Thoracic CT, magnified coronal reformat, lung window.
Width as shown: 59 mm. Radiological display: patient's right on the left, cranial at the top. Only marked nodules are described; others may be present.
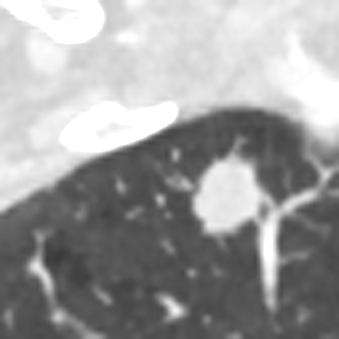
This plane shows a solid nodule of about 14 by 11 mm in the lung. It is of uniform soft-tissue density and hides the vessels within it.